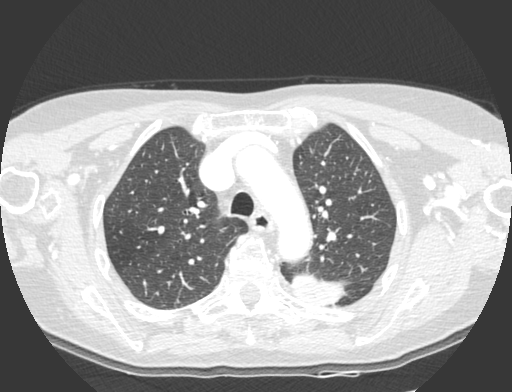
Thoracic CT, axial image through the upper lungs, lung window settings.
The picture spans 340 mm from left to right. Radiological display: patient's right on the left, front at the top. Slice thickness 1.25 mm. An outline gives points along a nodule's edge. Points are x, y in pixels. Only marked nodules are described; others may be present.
On this image: A solid mass is seen in the upper zone of the left lung, posteriorly; it measures about 37 by 20 mm on this slice. It is of uniform soft-tissue density and hides the vessels within it. Outline: 291,284 294,293 298,298 318,307 335,304 345,294 341,283 319,281 317,278 311,275 297,276 293,279 293,282.